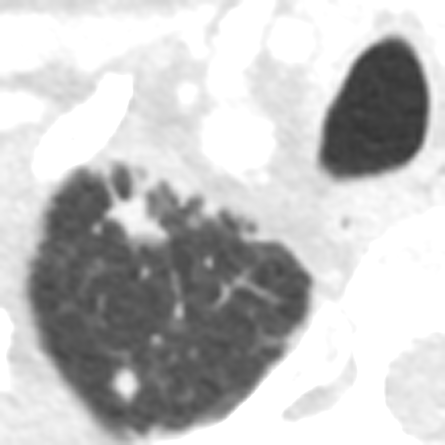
CT of the lungs, enlarged transverse slice, lung window (level -600, width 1500 HU).
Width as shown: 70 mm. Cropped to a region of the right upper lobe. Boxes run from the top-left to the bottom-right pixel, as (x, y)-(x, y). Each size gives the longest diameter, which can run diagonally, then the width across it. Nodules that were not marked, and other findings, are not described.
On this image: This slice shows at least two nodules. (1) 0.6 x 0.5 cm nodule in the right lung, close to the pleura, within (114, 364)-(142, 402). (2) Irregular nodule or cluster of touching nodules, 1.2 x 1.1 cm, in the right upper lobe, abutting the pleura, within (104, 176)-(170, 248).
Summary: Multiple pulmonary nodules, up to 1.2 cm here.